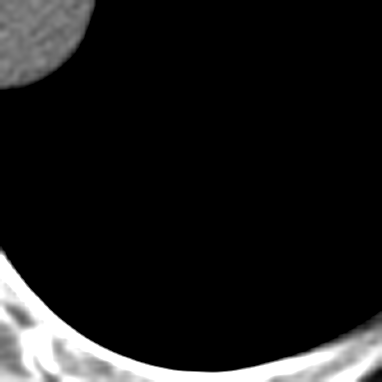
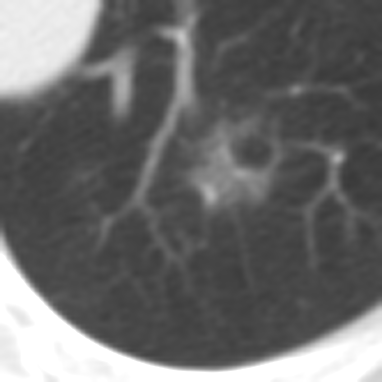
Chest CT, magnified axial image, mediastinal window, then lung window.
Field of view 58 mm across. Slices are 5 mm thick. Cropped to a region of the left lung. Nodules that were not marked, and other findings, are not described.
- Findings: This slice shows a pulmonary nodule of about 12 by 12 mm in the left lung, away from the chest wall.
- Impression: Pulmonary nodule in the left lung, 12 mm.